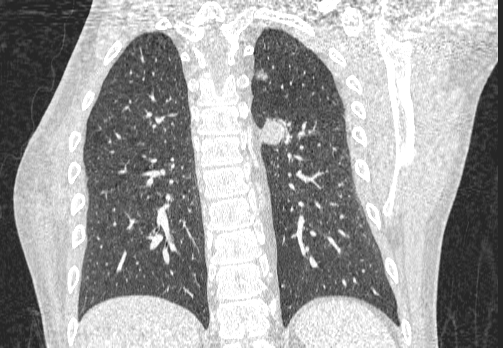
CT of the chest, contrast-enhanced, coronal reconstruction, lung window settings.
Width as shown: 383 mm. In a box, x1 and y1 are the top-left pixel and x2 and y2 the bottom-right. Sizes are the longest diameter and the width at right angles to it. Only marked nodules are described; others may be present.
Description: Two nodules are seen on this plane. (1) Subsolid nodule, 1.1 x 0.8 cm, in the upper zone of the left lung, within x1=255 y1=71 x2=267 y2=78. (2) Solid nodule, 2.0 x 1.9 cm, in the left mid lung, within x1=262 y1=120 x2=284 y2=143.
IMPRESSION: Multiple pulmonary nodules in the left lung, up to 2.0 cm here.